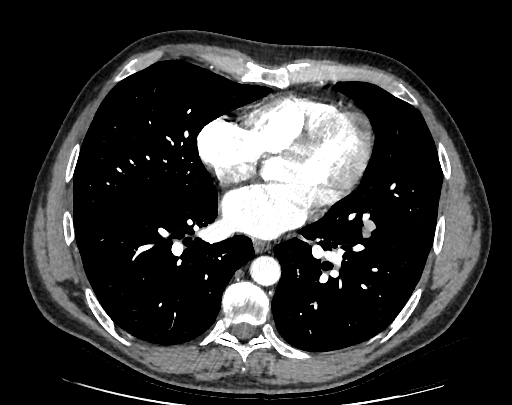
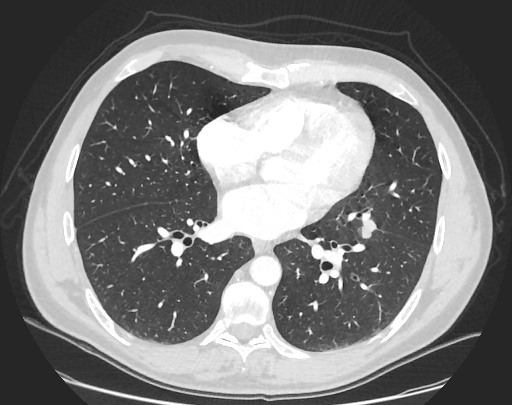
Chest CT, contrast-enhanced, axial slice, mediastinal window, then lung window.
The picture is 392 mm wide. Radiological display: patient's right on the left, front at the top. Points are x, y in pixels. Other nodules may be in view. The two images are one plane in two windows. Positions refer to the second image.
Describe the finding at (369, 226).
Solid nodule in the left lung, surrounded by aerated lung, about 1.6 x 1.2 cm. It is of soft-tissue attenuation, about 60 HU.